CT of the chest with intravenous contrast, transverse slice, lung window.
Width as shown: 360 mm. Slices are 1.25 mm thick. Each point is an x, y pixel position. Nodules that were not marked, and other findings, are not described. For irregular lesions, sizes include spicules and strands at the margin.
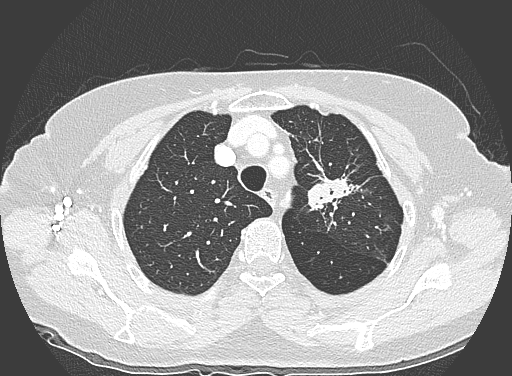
Findings: There is a solid lung mass in the left upper zone, measuring about 37 x 20 mm. It lies at (326, 193).